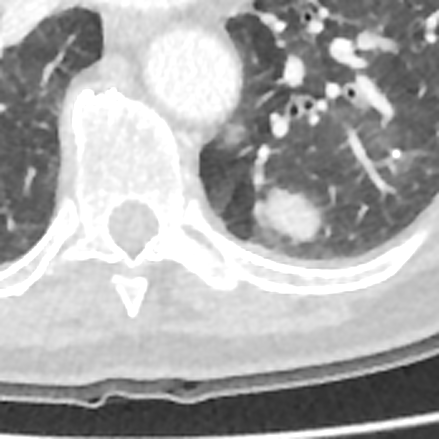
Chest CT, six enlarged axial slices from top to bottom, lung window.
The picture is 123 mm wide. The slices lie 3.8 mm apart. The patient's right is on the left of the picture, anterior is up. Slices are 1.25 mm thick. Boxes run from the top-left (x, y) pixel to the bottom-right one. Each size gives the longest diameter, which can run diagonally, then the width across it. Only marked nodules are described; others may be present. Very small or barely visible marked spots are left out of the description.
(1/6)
This slice shows two pulmonary nodules. (1) 7 mm solid nodule, within (225, 126) to (246, 148). (2) Solid nodule, 17 x 14 mm, within (267, 187) to (322, 241).
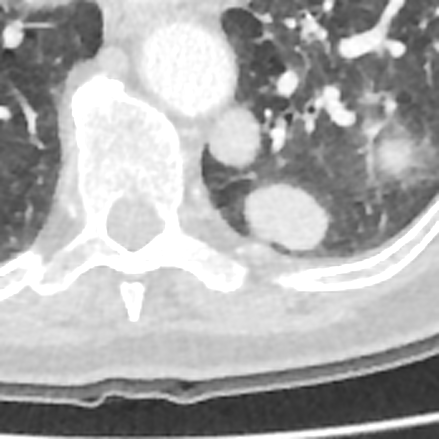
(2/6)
At least two nodules are seen on this slice. (1) Solid nodule, 18 x 16 mm, within (209, 106) to (264, 168). (2) Solid nodule, 26 x 18 mm, within (245, 184) to (330, 251).
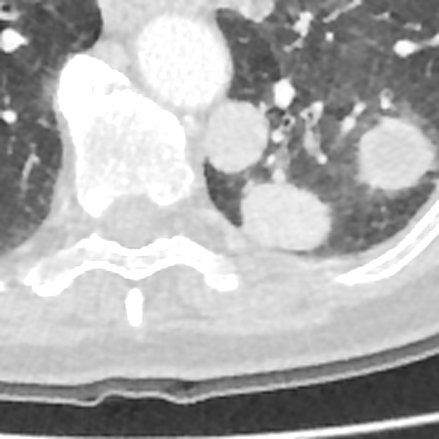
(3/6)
This slice shows at least three nodules. (1) 22 x 17 mm solid nodule, within (204, 101) to (269, 171). (2) 26 x 18 mm solid nodule, within (242, 184) to (332, 249). (3) 22 x 19 mm solid nodule, within (358, 119) to (433, 191).
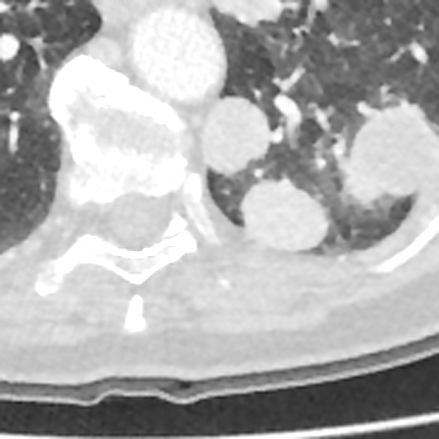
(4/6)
This slice shows at least two nodules. (1) Solid nodule, 22 x 20 mm, within (202, 98) to (271, 173). (2) 25 x 21 mm solid nodule, within (242, 179) to (330, 249).
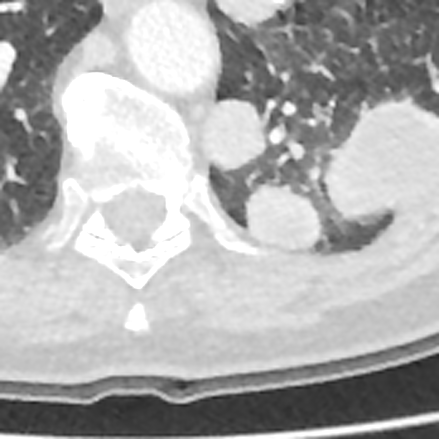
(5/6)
At least two nodules are seen on this slice. (1) Solid nodule, 20 x 19 mm, within (204, 103) to (266, 171). (2) Solid nodule, 23 x 19 mm, within (247, 187) to (324, 251).
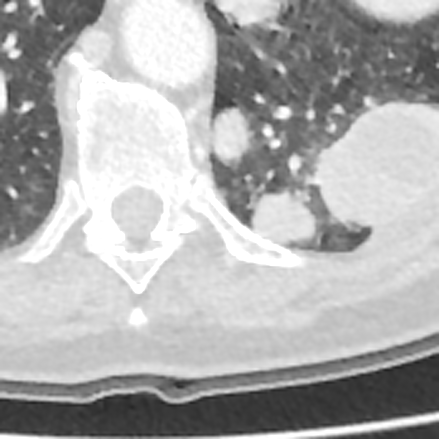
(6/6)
This slice shows at least two nodules. (1) 16 x 10 mm solid nodule, within (214, 108) to (246, 163). (2) Solid nodule, 19 x 14 mm, within (255, 193) to (319, 241).
Conclusion: Multiple pulmonary nodules.